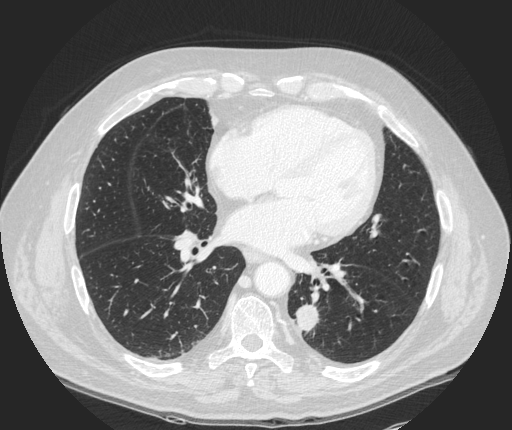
CT of the lungs with intravenous contrast, an overview slice, then enlarged views.
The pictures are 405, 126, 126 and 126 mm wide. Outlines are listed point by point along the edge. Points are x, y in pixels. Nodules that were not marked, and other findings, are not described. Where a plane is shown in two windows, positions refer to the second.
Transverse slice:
There is a solid nodule in the left lung, posterior, measuring about 2.3 x 2.0 cm. Outline: 306,303 300,307 296,313 296,317 298,325 304,331 310,331 319,323 319,313 313,305.
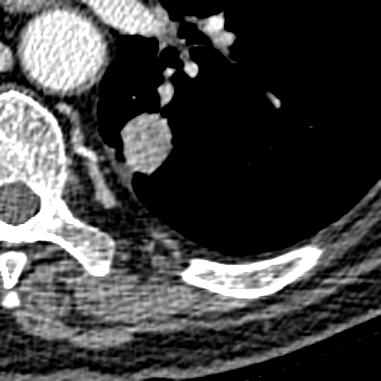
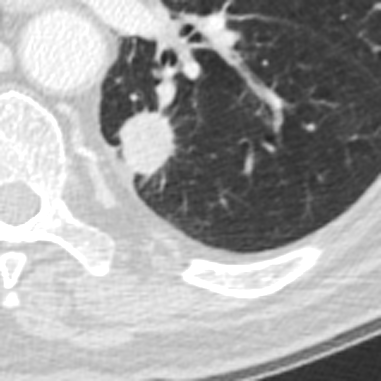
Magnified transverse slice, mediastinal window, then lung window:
The nodule measures about 2.3 x 2.0 cm here. It is of soft-tissue attenuation, about 80 HU. Its outline runs through 144,108 133,115 120,132 122,156 139,176 154,176 176,156 176,132 162,113.
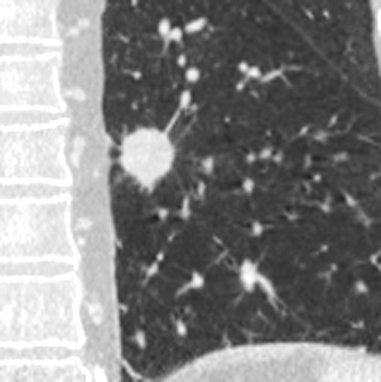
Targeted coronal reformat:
It measures about 2.0 x 1.8 cm on this plane. Its outline runs through 141,127 130,136 123,137 122,163 127,171 141,179 144,187 153,187 170,167 175,149 165,130.
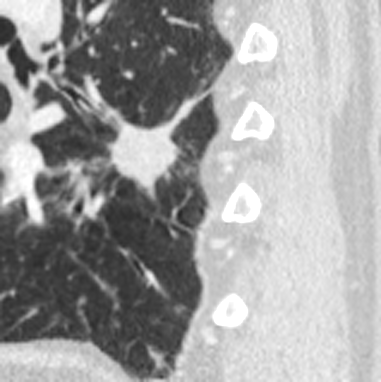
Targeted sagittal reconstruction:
The nodule measures about 2.3 x 2.2 cm here. Outline: 122,128 112,147 113,159 119,169 139,178 143,187 153,187 156,178 166,172 176,158 173,136 175,128.
Impression: Solid nodule in the left lung. It measures 2.3 x 2.0 cm on its widest slice and 20 mm from top to bottom, volume about 4.1 mL.